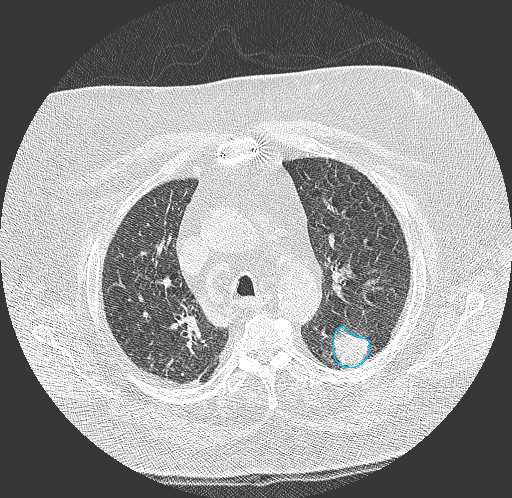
Chest CT, axial image, lung window settings.
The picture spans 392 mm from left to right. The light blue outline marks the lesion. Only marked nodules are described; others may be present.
Findings: There is a solid mass in the left upper zone, posteriorly, measuring about 31 x 28 mm.